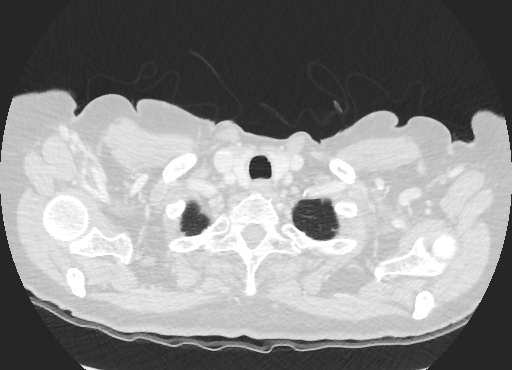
Chest CT with intravenous contrast, five axial slices from top to bottom, lung window.
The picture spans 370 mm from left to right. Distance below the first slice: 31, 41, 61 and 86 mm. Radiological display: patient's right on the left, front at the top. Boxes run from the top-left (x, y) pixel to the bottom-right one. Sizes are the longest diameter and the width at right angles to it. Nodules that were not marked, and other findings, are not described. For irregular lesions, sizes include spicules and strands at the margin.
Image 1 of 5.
No nodule is recorded at this level.
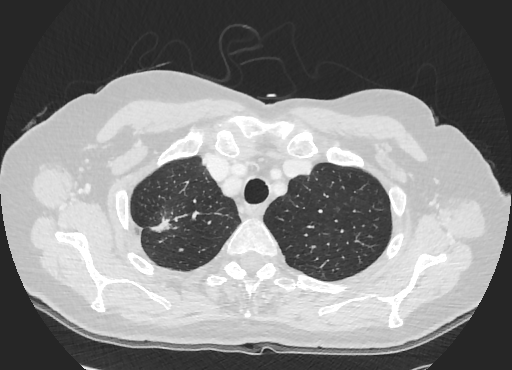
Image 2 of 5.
This slice shows a solid mass of about 1.6 x 1.0 cm in the upper zone of the right lung. It is larger on the slices below. Its bounding box is (150, 218) to (171, 233).
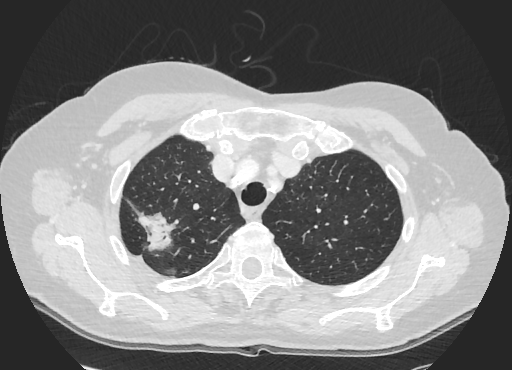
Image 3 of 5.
It measures about 3.3 x 2.8 cm on this slice. Position: (137, 212) to (176, 251).
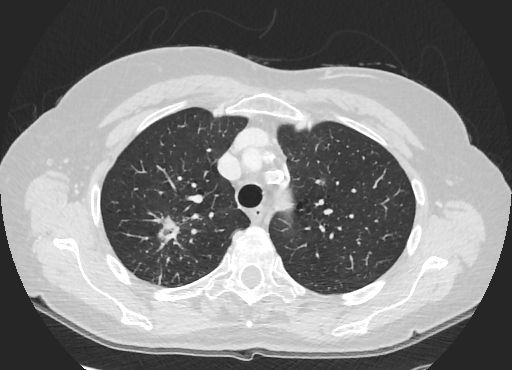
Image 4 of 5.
At this level it is about 2.2 x 1.6 cm. It is larger on the slices above. It lies within (157, 215) to (179, 244).
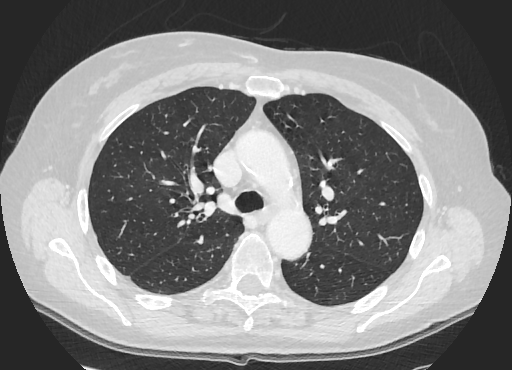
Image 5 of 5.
No marked nodule on this slice.
Summary: Solid mass in the right upper lung, up to 3.3 cm on these images.